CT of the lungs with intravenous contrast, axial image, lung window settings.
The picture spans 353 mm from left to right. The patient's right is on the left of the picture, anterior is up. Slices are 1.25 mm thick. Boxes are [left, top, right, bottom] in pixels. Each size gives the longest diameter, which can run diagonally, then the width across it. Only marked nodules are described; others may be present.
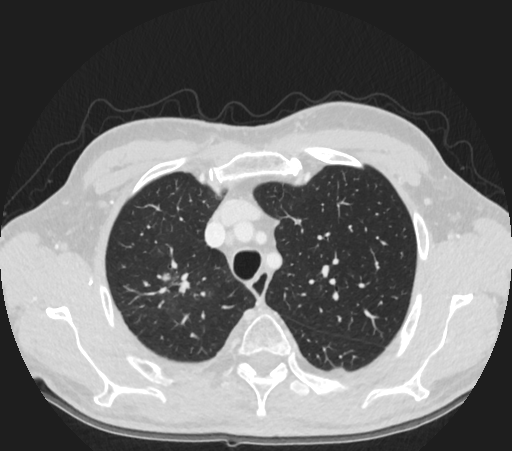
Nodule in the right upper zone, away from the chest wall, about 0.5 x 0.5 cm. Location on the image: [164, 274, 170, 280].